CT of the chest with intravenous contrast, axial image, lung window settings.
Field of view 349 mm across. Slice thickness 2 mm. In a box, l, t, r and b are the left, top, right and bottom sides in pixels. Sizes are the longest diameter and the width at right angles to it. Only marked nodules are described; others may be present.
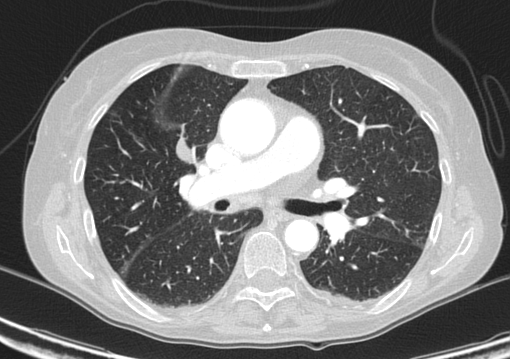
Solid nodule in the right mid lung, about 1.8 x 1.0 cm. Its bounding box is l=176, t=138, r=192, b=163.